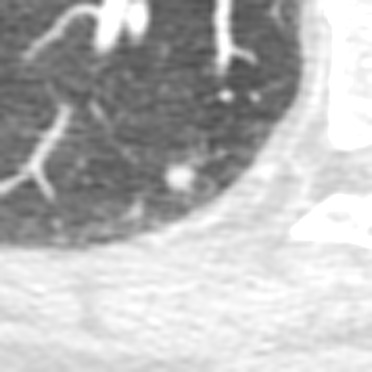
CT of the lungs, enlarged axial slice, lung window.
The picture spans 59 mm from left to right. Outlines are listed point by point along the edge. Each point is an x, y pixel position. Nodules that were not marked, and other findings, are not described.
There is a nodule in the lung, close to the pleura, measuring about 4 mm. Its outline runs through 175,169 169,183 177,191 191,190 195,173 188,167.